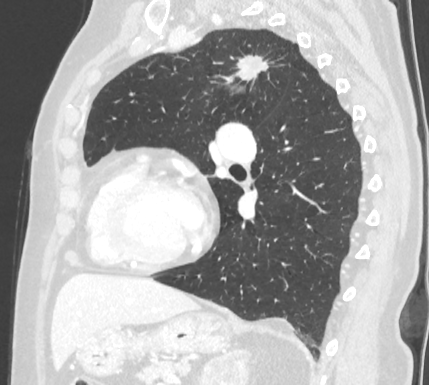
CT of the lungs with intravenous contrast, sagittal reformatted image, lung window settings.
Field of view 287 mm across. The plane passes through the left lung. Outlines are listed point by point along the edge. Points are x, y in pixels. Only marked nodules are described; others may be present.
There is a solid nodule in the left upper lobe, measuring about 23 x 16 mm. It is of uniform soft-tissue density and hides the vessels within it. Its edge follows (237, 75) (240, 75) (244, 80) (248, 80) (257, 75) (261, 69) (266, 69) (268, 67) (268, 63) (264, 63) (261, 57) (242, 58) (239, 61) (239, 67) (241, 70) (237, 73).